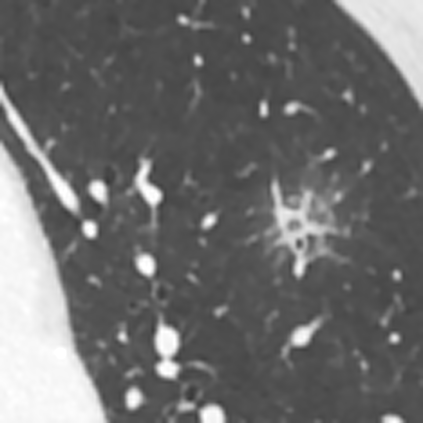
CT of the lungs, enlarged transverse slice, lung window.
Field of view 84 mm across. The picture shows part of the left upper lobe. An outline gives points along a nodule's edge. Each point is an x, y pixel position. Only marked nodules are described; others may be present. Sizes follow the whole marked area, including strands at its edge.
FINDINGS: Cluster of touching nodules or irregular nodule in the left upper lobe, away from the chest wall, about 2.0 x 1.2 cm. Its edge follows 273,182 279,244 293,248 302,280 310,268 311,239 325,256 328,237 339,230 311,216 308,192 293,208.